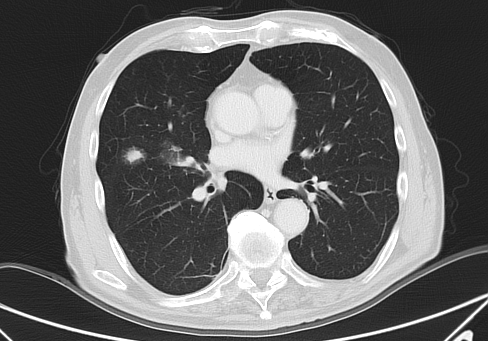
CT of the lungs, contrast-enhanced, axial image, lung window settings.
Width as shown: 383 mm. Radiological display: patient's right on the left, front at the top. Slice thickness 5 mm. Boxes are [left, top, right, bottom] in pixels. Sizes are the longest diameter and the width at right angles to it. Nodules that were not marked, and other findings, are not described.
On this image: Pulmonary nodule in the right lung, about 1.5 x 1.2 cm. Its bounding box is [126, 150, 144, 164].